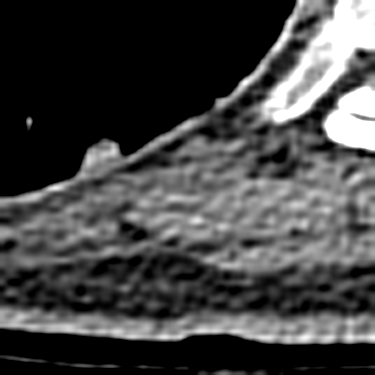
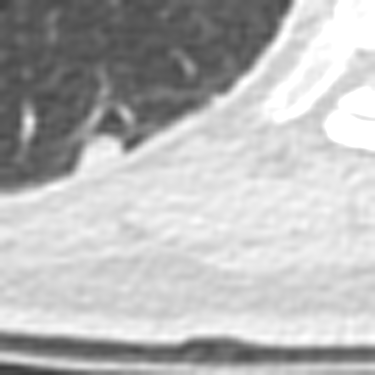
Thoracic CT, multiplanar views of a nodule.
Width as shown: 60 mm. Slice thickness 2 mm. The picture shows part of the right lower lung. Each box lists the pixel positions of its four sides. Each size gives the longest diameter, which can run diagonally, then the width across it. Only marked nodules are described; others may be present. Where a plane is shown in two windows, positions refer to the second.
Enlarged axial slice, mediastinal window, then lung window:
This slice shows a solid nodule of about 8 by 5 mm in the right lower lung. Location on the image: left=78, top=140, right=126, bottom=172.
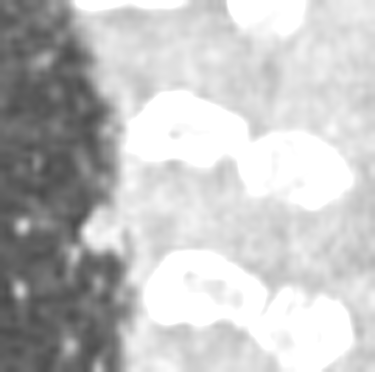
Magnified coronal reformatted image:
This plane shows a solid nodule of about 8 mm in the right lower zone. It lies within left=84, top=208, right=127, bottom=251.
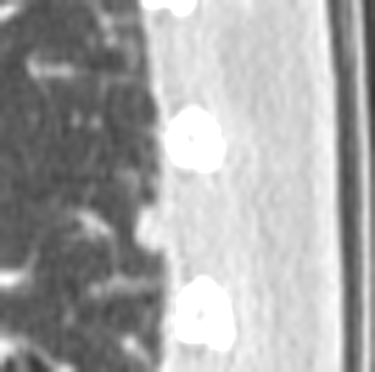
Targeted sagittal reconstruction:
There is an ovoid solid nodule in the right lower lung, measuring about 8 by 5 mm. Its bounding box is left=140, top=208, right=168, bottom=251.
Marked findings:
Solid nodule in the lower zone of the right lung. It has a volume of about 160 mm³ and a craniocaudal extent of 7 mm.